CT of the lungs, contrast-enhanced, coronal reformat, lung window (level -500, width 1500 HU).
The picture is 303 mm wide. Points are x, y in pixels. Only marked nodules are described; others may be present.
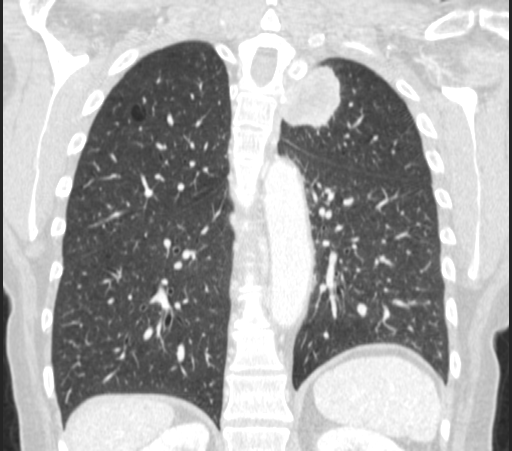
On this image: Solid lung mass in the upper zone of the left lung, about 4.3 x 3.0 cm. It is of uniform soft-tissue density and hides the vessels within it. It lies at (313, 105).
Summary: Solid lung mass in the upper zone of the left lung, 4.3 cm.